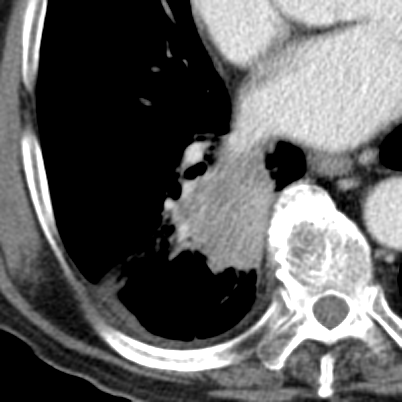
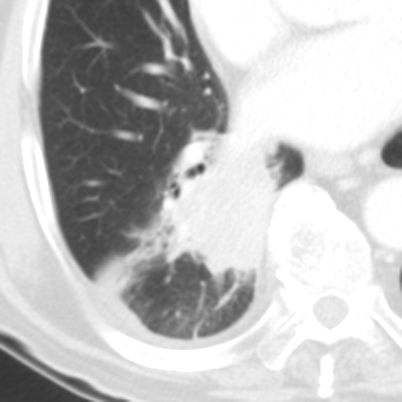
CT of the chest, enlarged axial slice, mediastinal window, then lung window.
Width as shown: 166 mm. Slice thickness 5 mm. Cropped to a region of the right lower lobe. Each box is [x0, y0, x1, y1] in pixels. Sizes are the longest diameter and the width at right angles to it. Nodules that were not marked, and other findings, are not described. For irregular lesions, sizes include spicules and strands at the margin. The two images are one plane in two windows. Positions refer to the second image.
Group of merging nodules or irregular mass in the right lower lobe, about 96 x 62 mm. Position: [95, 110, 285, 299].